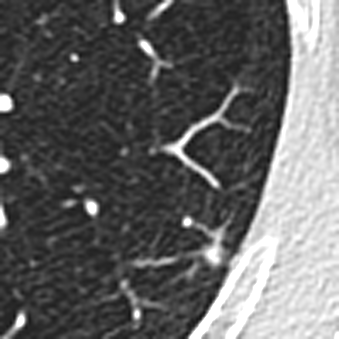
Chest CT, enlarged axial slice, lung window (level -500, width 1500 HU).
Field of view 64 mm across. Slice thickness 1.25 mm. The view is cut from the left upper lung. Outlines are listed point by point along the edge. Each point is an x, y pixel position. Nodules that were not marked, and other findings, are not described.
Solid pulmonary nodule in the left upper lung, about 5 mm. Its edge follows (222, 239) (207, 252) (211, 263) (219, 267) (230, 255).